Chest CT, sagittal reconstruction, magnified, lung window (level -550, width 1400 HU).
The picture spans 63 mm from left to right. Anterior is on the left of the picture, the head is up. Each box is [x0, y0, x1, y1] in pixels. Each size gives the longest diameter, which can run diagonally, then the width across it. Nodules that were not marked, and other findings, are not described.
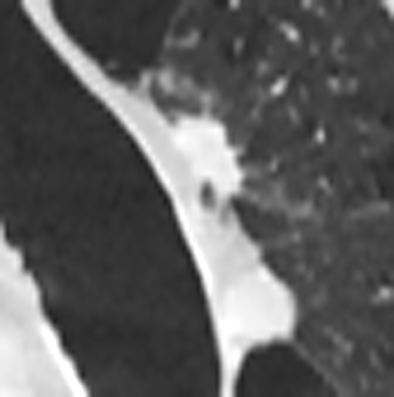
FINDINGS: Solid nodule in the lung, about 15 x 9 mm. It is dense throughout, with no ground-glass part. It lies within [172, 117, 242, 194].
Impression: Solid nodule in the lung, 15 mm.